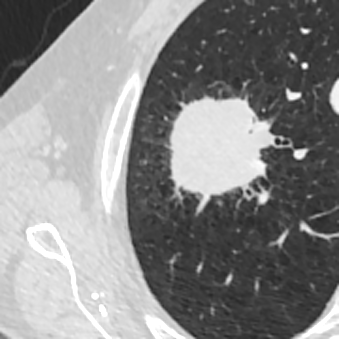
CT of the chest, magnified transverse slice, lung window settings.
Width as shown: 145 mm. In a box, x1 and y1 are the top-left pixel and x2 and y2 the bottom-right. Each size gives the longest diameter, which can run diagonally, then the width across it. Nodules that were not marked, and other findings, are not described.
- Findings: This slice shows a solid mass of about 50 by 44 mm in the lung, away from the chest wall.
- Appearance: It is of uniform soft-tissue density and hides the vessels within it.
- Position: Its bounding box is x1=171 y1=98 x2=274 y2=207.
- Impression: Solid mass in the lung, 50 mm.